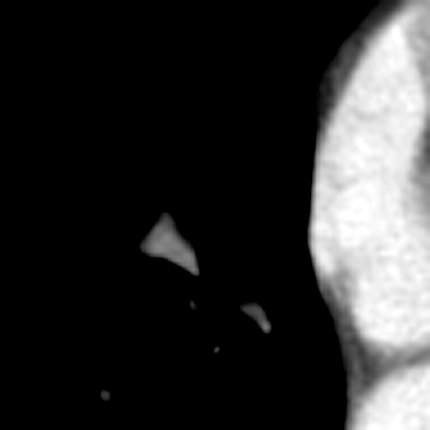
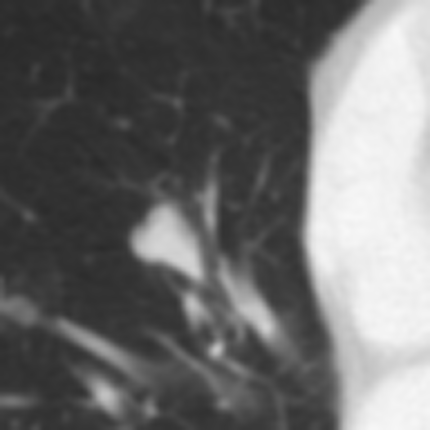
Thoracic CT, enlarged axial image, shown in a soft-tissue window and a lung window.
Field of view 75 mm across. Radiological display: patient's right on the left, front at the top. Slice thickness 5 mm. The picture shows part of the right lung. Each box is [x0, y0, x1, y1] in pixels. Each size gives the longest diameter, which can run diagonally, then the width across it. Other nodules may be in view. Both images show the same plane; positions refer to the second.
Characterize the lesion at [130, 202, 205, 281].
Solid pulmonary nodule in the right lung, surrounded by aerated lung, about 16 by 11 mm.